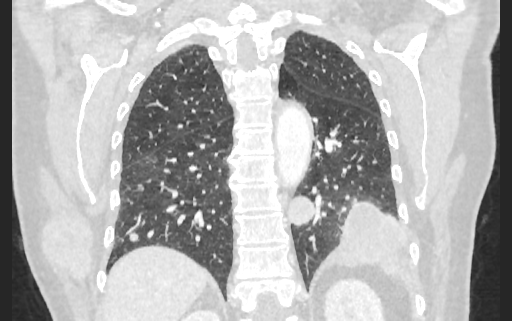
CT of the lungs, contrast-enhanced, coronal reformat, lung window settings.
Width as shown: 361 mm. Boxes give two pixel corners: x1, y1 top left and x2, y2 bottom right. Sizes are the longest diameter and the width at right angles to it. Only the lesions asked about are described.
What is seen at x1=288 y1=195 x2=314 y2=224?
Solid pulmonary nodule in the left lower lobe, about 22 x 19 mm. It is dense throughout, with no ground-glass part.